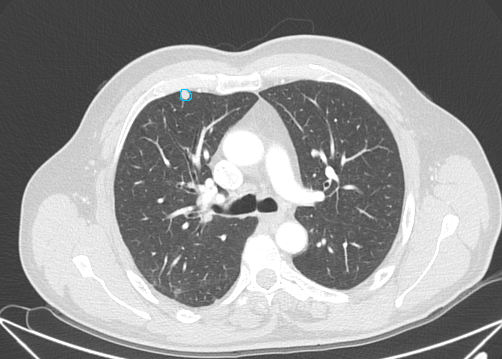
CT of the chest with intravenous contrast, axial image, lung window settings.
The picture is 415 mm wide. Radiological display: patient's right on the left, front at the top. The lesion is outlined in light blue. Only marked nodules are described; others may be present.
This slice shows a pulmonary nodule of about 9 mm in the right lung, anteriorly, in contact with the chest wall pleura.